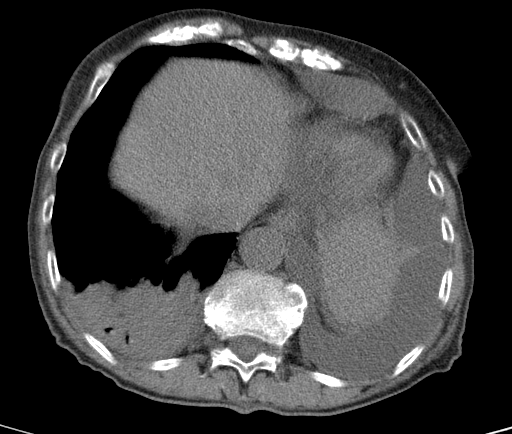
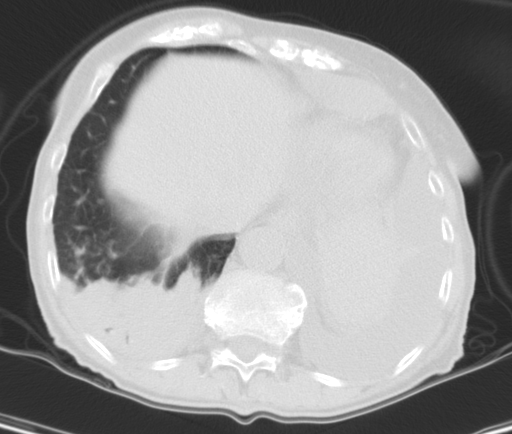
CT of the chest, non-contrast, axial slice, mediastinal window, then lung window.
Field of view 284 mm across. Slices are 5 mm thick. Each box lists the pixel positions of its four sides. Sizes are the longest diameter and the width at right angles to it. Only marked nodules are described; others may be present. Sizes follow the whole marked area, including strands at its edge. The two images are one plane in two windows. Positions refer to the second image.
FINDINGS: At least two lesions are seen on this slice. (1) Nodule, 0.7 x 0.5 cm, in the right lung, posteriorly, close to the pleura, within left=74, top=247, right=86, bottom=256. (2) Group of merging nodules or irregular mass, 9.2 x 6.2 cm, in the right lung, posteriorly, within left=59, top=257, right=217, bottom=358.
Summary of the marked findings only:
Multiple pulmonary lesions in the right lung, up to 9.2 cm here.